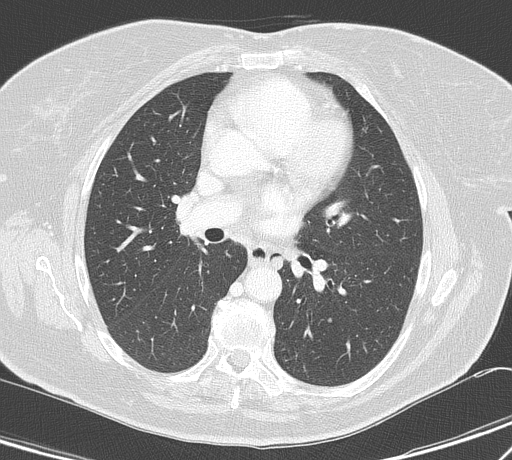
Thoracic CT with intravenous contrast, axial image, lung window (level -600, width 1600 HU).
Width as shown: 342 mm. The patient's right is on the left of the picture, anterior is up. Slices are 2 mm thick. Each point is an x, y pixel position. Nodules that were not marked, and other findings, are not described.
On this image: A nodule is seen in the left mid zone, posterior; it measures about 0.4 x 0.3 cm on this slice. It lies at (329, 320).